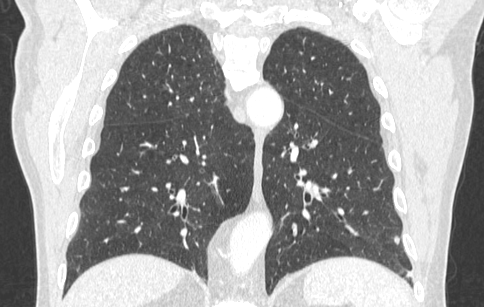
Chest CT, coronal reformat, lung window (level -600, width 1500 HU).
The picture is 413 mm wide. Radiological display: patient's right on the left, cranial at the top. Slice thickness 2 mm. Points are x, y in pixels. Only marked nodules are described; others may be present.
- Findings: An ovoid solid nodule is seen in the left basal lung; it measures about 7 by 5 mm on this plane.
- Appearance: It is dense throughout, with no ground-glass part.
- Position: (397, 239).